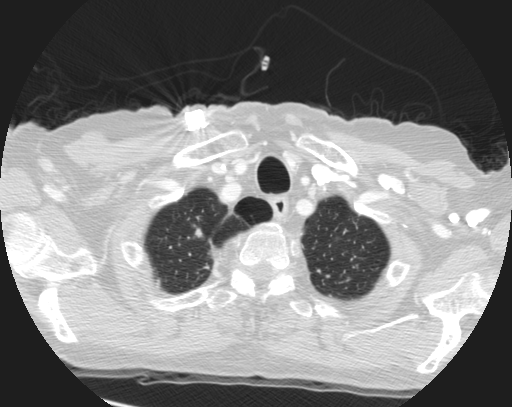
Thoracic CT with intravenous contrast, seven axial slices from top to bottom, lung window (level -450, width 1500 HU).
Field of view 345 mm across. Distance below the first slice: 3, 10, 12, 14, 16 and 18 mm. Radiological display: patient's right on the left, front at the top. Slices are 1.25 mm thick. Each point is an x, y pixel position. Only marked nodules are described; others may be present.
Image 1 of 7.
This slice shows four pulmonary nodules. (1) 0.6 x 0.5 cm nodule in the apical zone of the right lung, at (199, 232). (2) Nodule, 0.5 x 0.4 cm, in the right apical zone, posteriorly, against the mediastinum or hilum, at (207, 267). (3) Nodule, 0.4 x 0.2 cm, in the left apical zone, posterior, at (317, 271). (4) 0.3 x 0.3 cm nodule in the left apical zone, posteriorly, at (327, 276).
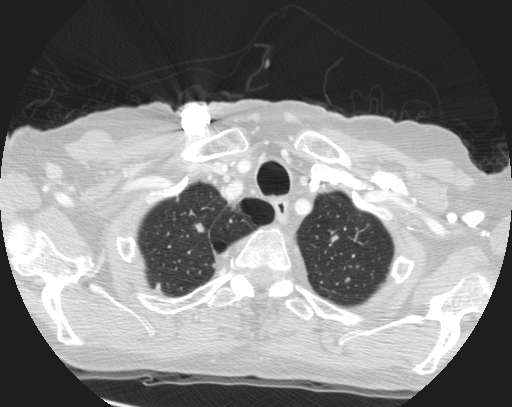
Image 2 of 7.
This slice shows five pulmonary nodules. (1) Nodule, 0.8 x 0.6 cm, in the right apical zone, surrounded by aerated lung, at (200, 227). (2) 0.3 x 0.3 cm nodule in the right apical lung, posterior, abutting the mediastinal or hilar structures, at (213, 265). (3) Nodule, 0.4 x 0.3 cm, in the apical zone of the right lung, away from the chest wall, at (231, 221). (4) Nodule, 0.5 x 0.4 cm, in the apical zone of the left lung, away from the chest wall, at (334, 238). (5) Nodule, 0.4 x 0.4 cm, in the apical zone of the left lung, posteriorly, at (347, 279).
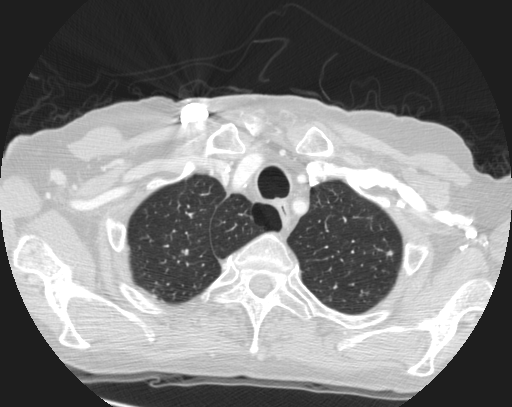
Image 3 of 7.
Nodule in the apical zone of the left lung, about 0.4 x 0.3 cm. Location on the image: (389, 253).
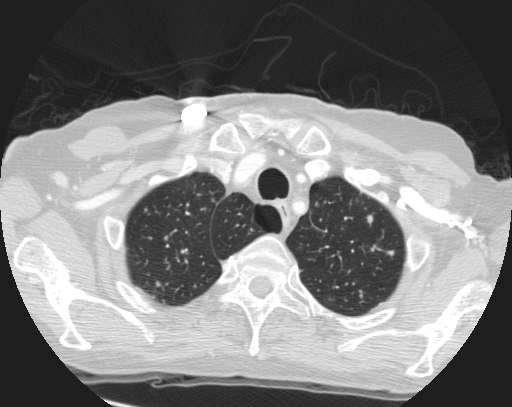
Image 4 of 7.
This slice shows three pulmonary nodules. (1) 0.4 x 0.4 cm nodule in the apical zone of the right lung, posteriorly, at (159, 283). (2) Nodule, 0.6 x 0.5 cm, in the left upper lung, close to the pleura, at (370, 219). (3) 0.5 x 0.4 cm nodule in the apical zone of the left lung, subpleural, at (391, 252).
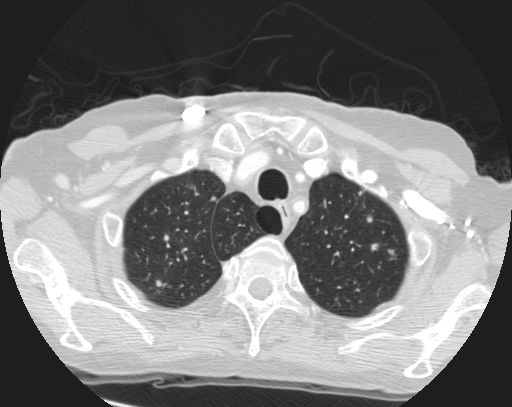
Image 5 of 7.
Six nodules are seen on this slice. (1) 0.5 x 0.5 cm nodule in the right apical zone, posteriorly, close to the pleura, at (158, 284). (2) 0.5 x 0.4 cm nodule in the right apical zone, away from the chest wall, at (165, 238). (3) 0.5 x 0.4 cm nodule in the right apical lung, anteriorly, at (213, 198). (4) Nodule, 0.6 x 0.4 cm, in the upper zone of the left lung, subpleural, at (369, 218). (5) Nodule, 0.7 x 0.4 cm, in the upper zone of the left lung, surrounded by aerated lung, at (375, 246). (6) Nodule, 0.6 x 0.5 cm, in the apical zone of the left lung, subpleural, at (391, 251).
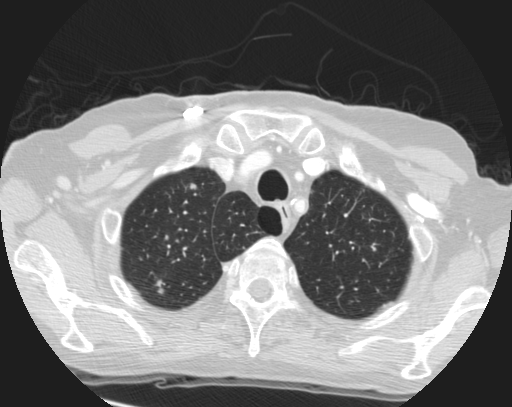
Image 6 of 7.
This slice shows four pulmonary nodules. (1) Nodule, 0.4 x 0.3 cm, in the right apical lung, posteriorly, subpleural, at (159, 284). (2) Nodule, 0.5 x 0.4 cm, in the right apical lung, posteriorly, peripheral, at (162, 290). (3) Nodule, 0.3 x 0.3 cm, in the right apical zone, at (166, 237). (4) Nodule, 0.5 x 0.5 cm, in the right apical lung, anterior, at (193, 186).
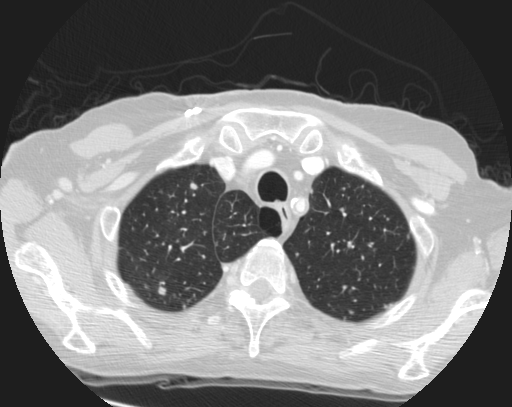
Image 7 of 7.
There are four pulmonary nodules on this slice. (1) Nodule, 0.6 x 0.5 cm, in the apical zone of the right lung, posterior, peripheral, at (162, 291). (2) 0.6 x 0.5 cm nodule in the right apical lung, anteriorly, at (193, 186). (3) Nodule, 0.3 x 0.2 cm, in the upper zone of the left lung, at (296, 254). (4) 0.4 x 0.3 cm nodule in the left upper lung, posterior, subpleural, at (350, 312).
IMPRESSION: Multiple pulmonary nodules in both lungs.